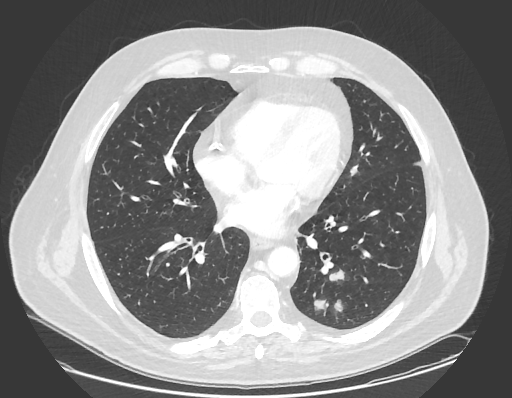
Chest CT with intravenous contrast, axial image, lung window.
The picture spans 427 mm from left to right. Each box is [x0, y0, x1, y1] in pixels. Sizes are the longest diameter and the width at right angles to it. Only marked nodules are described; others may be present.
FINDINGS: Four nodules are seen on this slice. (1) Solid pulmonary nodule, 13 x 12 mm, in the left lung, posterior, within [314, 299, 327, 310]. (2) Solid pulmonary nodule, 15 x 9 mm, in the left lower lung, posteriorly, away from the chest wall, within [328, 269, 344, 282]. (3) 11 x 7 mm solid pulmonary nodule in the left lower lung, posterior, close to the pleura, within [335, 299, 342, 311]. (4) Solid pulmonary nodule, 9 x 5 mm, in the left lower lung, within [350, 167, 357, 176].
Summary: Multiple pulmonary nodules in the left lung, up to 15 mm here.